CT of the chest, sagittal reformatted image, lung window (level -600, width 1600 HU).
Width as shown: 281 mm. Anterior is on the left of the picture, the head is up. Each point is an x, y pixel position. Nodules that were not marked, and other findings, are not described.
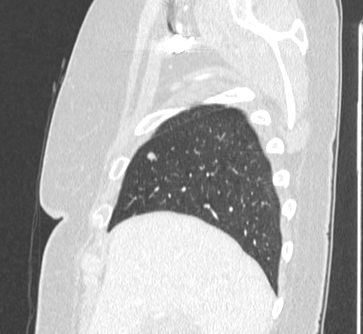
Nodule in the mid zone, about 6 x 4 mm. Location on the image: (151, 155).